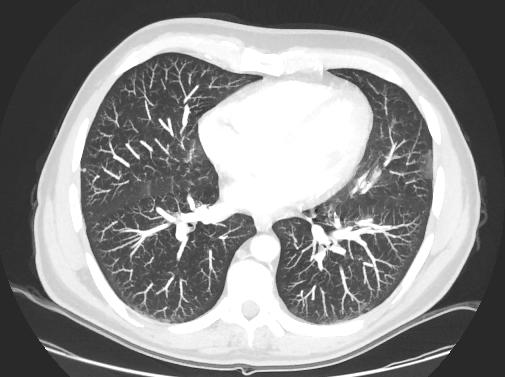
Thoracic CT, contrast-enhanced, 10 mm axial MIP, lung window settings.
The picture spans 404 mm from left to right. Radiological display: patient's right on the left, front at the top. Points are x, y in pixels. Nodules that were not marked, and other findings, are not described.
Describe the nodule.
Nodule in the right lung, about 4 mm.
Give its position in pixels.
Location on the image: (85, 170).